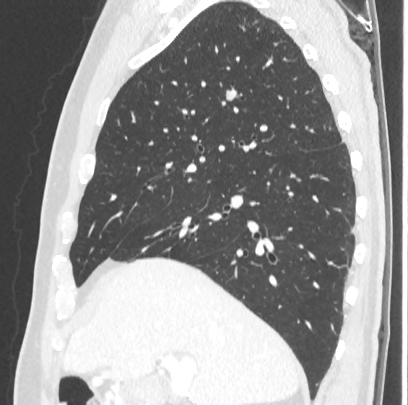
CT of the chest, contrast-enhanced, sagittal reformatted image, lung window.
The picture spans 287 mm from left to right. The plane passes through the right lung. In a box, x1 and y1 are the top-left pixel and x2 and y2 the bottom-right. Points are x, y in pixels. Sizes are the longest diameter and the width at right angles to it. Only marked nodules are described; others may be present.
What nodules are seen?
There are two pulmonary nodules on this plane. (1) Solid lesion, 0.7 x 0.7 cm, in the right upper lobe, within x1=226 y1=91 x2=235 y2=100. (2) Pulmonary nodule, 0.4 x 0.4 cm, in the right mid lung, at (252, 203).